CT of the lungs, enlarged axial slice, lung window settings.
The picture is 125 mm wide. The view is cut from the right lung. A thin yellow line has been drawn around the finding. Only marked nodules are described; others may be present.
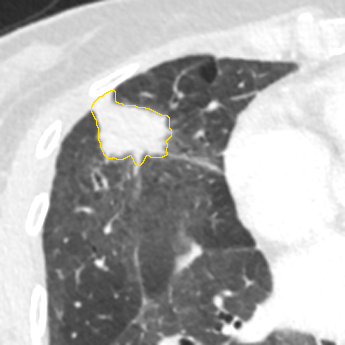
Findings: This slice shows a solid lung mass of about 31 x 24 mm in the right lung.